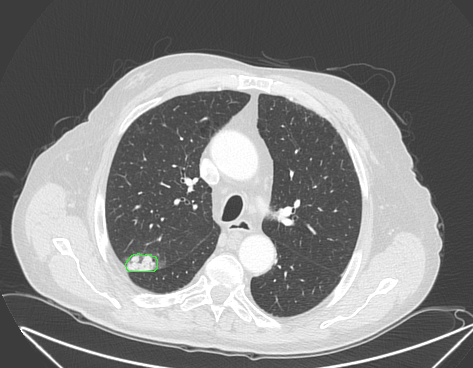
Chest CT with intravenous contrast, axial slice, lung window (level -600, width 1600 HU).
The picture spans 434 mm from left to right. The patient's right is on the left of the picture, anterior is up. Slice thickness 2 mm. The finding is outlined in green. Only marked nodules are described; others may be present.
{"findings": "An oval nodule is seen in the right upper zone, posterior; it measures about 28 by 17 mm on this slice.", "impression": "Nodule in the right upper lung, 28 mm."}